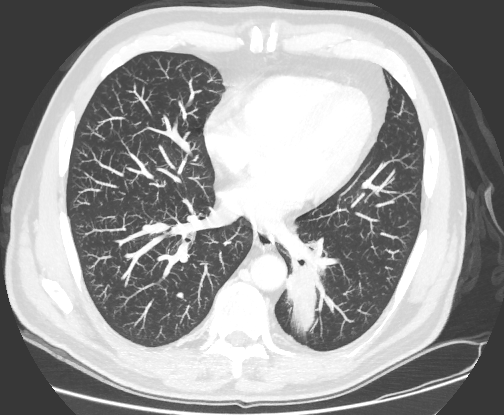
CT of the lungs, axial maximum intensity projection, 9 mm slab, lung window (level -600, width 1500 HU).
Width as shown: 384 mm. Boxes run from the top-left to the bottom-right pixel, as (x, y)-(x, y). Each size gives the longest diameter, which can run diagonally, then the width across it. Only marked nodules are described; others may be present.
FINDINGS: This projection shows a solid mass of about 4.9 x 2.5 cm in the left lower lobe, posterior. It lies within (286, 266)-(317, 329).
Summary: Solid mass in the left lower lobe, 4.9 cm.